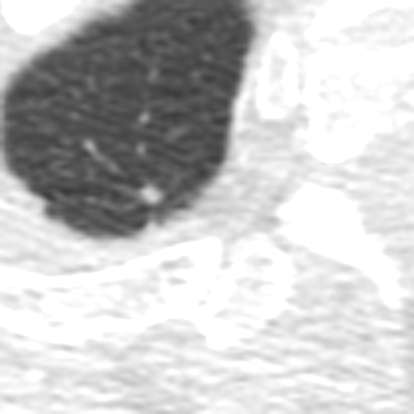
Thoracic CT, transverse slice, magnified, lung window (level -600, width 1500 HU).
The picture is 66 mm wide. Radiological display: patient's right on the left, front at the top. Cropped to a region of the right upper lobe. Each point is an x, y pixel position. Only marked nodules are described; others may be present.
A nodule is seen in the right upper lobe; it measures about 0.3 x 0.3 cm on this slice. Location on the image: (152, 196).